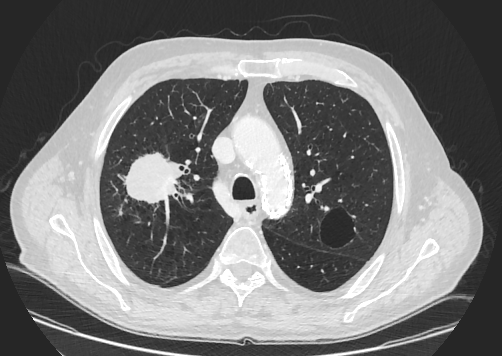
CT of the chest with intravenous contrast, transverse slice at the level of the upper lung zones, lung window.
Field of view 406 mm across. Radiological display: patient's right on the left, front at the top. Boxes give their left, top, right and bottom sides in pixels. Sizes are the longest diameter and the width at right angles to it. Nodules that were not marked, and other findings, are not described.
{"findings": "A solid mass is seen in the right upper lobe, surrounded by aerated lung; it measures about 4.9 x 4.0 cm on this slice.", "position": "left=125, top=153, right=183, bottom=202.", "impression": "4.9 cm solid mass in the right upper lobe."}